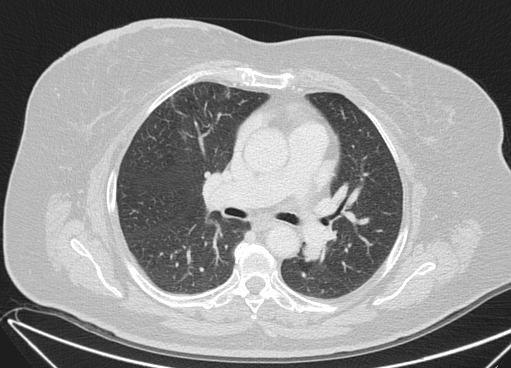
Chest CT, contrast-enhanced, axial slice, lung window (level -450, width 1500 HU).
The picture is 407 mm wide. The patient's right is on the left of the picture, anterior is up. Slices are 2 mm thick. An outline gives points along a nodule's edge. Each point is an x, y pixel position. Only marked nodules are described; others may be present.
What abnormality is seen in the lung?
Solid nodule in the left lung, posteriorly, about 18 by 16 mm.
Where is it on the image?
Its outline runs through 302,248 305,260 307,262 319,259 322,249 321,246 308,244.